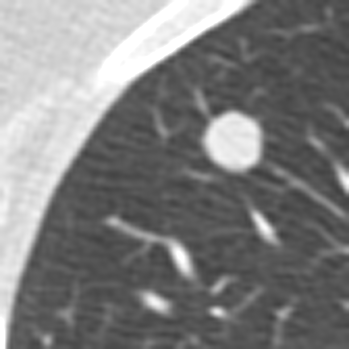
Thoracic CT, enlarged transverse slice, lung window.
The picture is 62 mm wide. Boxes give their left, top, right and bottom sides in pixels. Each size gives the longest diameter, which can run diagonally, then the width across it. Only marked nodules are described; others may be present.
Solid nodule in the lung, about 12 by 11 mm. Position: left=208, top=112, right=261, bottom=173.